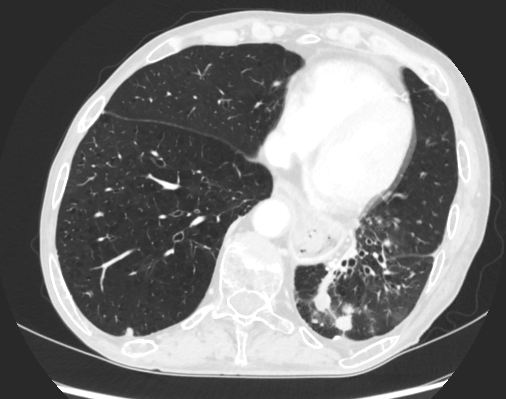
CT of the lungs, transverse slice, lung window (level -550, width 1400 HU).
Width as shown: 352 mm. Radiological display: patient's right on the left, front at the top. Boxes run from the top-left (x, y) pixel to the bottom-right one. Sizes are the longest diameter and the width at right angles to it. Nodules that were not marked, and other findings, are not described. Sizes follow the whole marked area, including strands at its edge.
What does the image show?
Group of merging nodules or irregular mass in the left lung, posteriorly, about 44 by 27 mm.
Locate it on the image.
Position: (312, 270) to (353, 331).